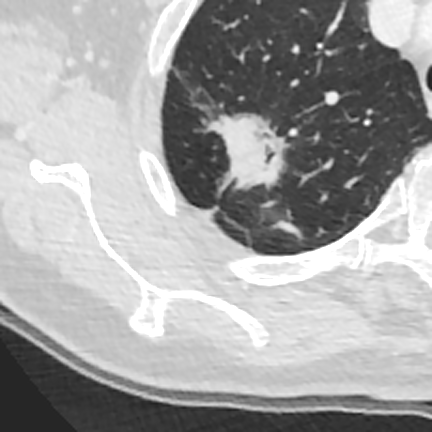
CT of the lungs, targeted transverse slice, lung window (level -500, width 1500 HU).
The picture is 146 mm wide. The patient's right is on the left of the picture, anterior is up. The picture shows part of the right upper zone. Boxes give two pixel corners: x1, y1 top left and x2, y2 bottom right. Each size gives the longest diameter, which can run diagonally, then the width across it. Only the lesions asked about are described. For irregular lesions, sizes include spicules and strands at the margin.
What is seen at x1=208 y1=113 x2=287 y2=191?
Solid mass in the upper zone of the right lung, about 3.1 x 2.8 cm.